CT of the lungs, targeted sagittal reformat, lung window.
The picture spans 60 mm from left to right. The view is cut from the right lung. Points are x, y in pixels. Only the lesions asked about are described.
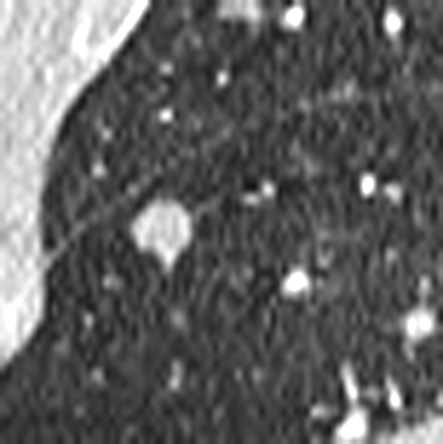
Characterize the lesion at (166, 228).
Solid pulmonary nodule in the right lung, about 7 mm. It is dense throughout, with no ground-glass part.